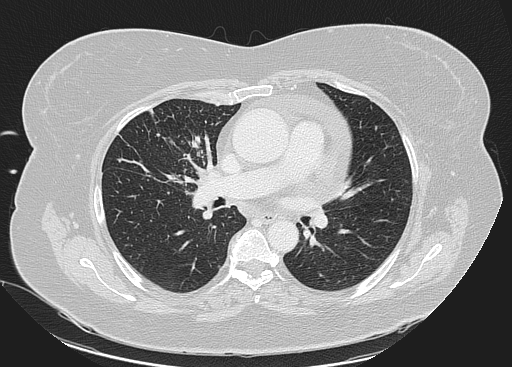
CT of the chest, contrast-enhanced, transverse slice, lung window (level -450, width 1500 HU).
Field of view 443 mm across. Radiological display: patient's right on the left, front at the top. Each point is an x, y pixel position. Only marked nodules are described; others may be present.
- Findings: A nodule is seen in the mid zone of the right lung, posteriorly; it measures about 4 mm on this slice.
- Position: It lies at (219, 266).